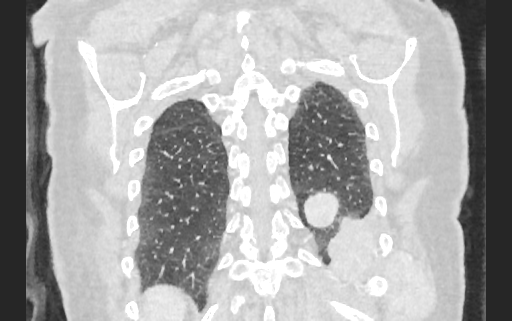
CT of the chest with intravenous contrast, coronal reconstruction, lung window (level -500, width 1500 HU).
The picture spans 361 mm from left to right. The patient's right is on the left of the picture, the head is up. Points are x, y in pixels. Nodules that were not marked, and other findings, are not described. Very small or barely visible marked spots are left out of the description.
On this image: A solid nodule is seen in the left basal zone; it measures about 28 by 25 mm on this plane. It is of uniform soft-tissue density and hides the vessels within it. It lies at (320, 211).
Summary: Basal zone of the left lung: solid nodule, 28 mm.